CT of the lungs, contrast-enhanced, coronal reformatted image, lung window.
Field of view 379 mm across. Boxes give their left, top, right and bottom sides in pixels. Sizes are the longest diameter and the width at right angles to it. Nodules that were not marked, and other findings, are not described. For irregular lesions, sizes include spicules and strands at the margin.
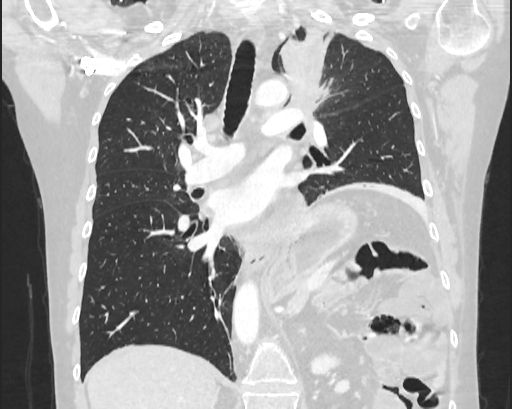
Irregular solid mass in the left lung, about 6.4 x 3.5 cm. It is of uniform soft-tissue density and hides the vessels within it. It lies within left=282, top=29, right=327, bottom=114.